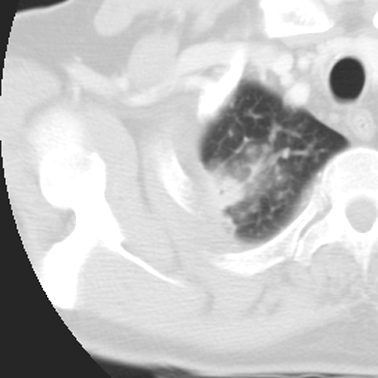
Thoracic CT, series of five enlarged axial images, cranial to caudal, lung window settings.
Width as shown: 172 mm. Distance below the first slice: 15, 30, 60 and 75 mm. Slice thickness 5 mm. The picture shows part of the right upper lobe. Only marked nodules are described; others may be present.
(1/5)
There is a solid mass in the right upper lobe, measuring about 4.4 x 3.7 cm.
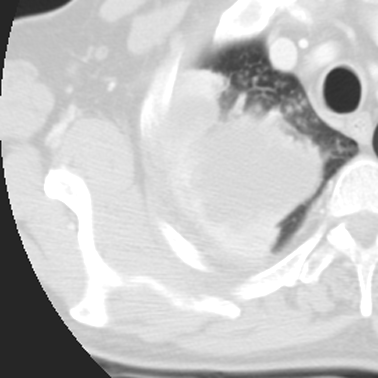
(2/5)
About 9.3 x 7.0 cm here.
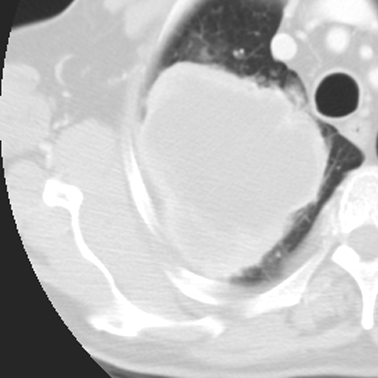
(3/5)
At this level it is about 10.3 x 8.6 cm. It is of uniform soft-tissue density and hides the vessels within it.
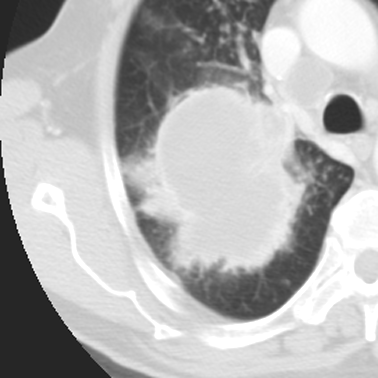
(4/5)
It measures about 9.2 x 8.9 cm on this slice.
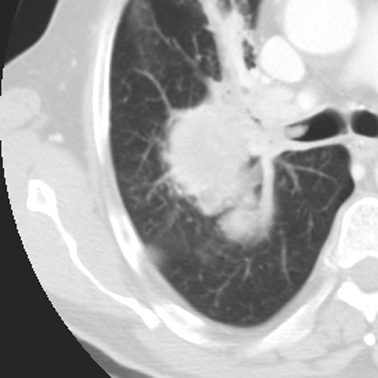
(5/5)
It measures about 9.4 x 5.4 cm on this slice.
Summary: Solid mass in the right upper lobe, up to 10.3 cm on these images. A lung mass over 3 cm is treated as cancer until proven otherwise and usually needs PET/CT and tissue sampling.